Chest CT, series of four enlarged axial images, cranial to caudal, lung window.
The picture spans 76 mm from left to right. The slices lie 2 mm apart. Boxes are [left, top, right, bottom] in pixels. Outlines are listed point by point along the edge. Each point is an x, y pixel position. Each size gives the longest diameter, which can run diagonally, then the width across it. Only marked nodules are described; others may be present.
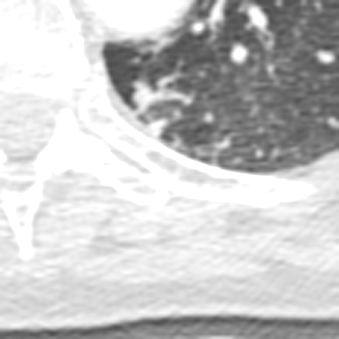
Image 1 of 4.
This slice shows an irregular nodule or cluster of touching nodules of about 0.6 x 0.5 cm in the lung. Its bounding box is [136, 86, 163, 107].
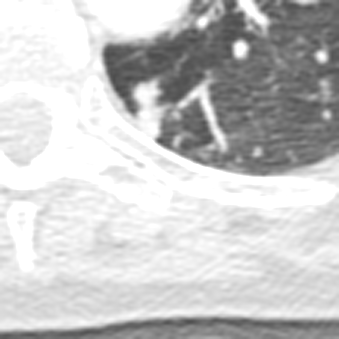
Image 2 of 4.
An irregular nodule or cluster of touching nodules is seen in the lung; it measures about 1.2 x 0.6 cm on this slice. It lies within [136, 83, 160, 137].
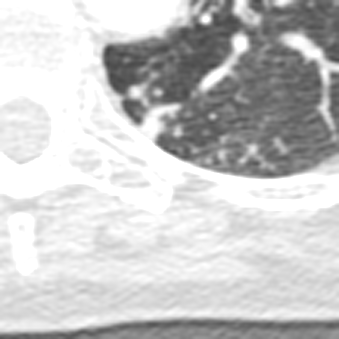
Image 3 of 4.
This slice shows an irregular nodule or cluster of touching nodules of about 1.3 x 0.5 cm in the lung. Its edge follows 133,86 130,101 144,107 142,128 155,138 164,122 149,106 143,86.
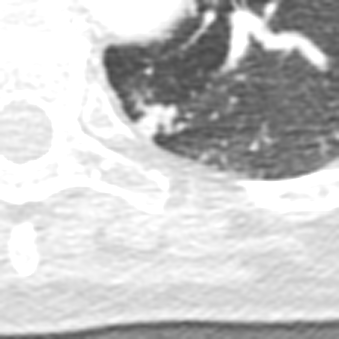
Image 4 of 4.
Solid nodule in the lung, about 1.0 x 0.8 cm. It lies within [139, 104, 179, 138].
Impression: Solid nodule in the lung, up to 1.3 cm on these images.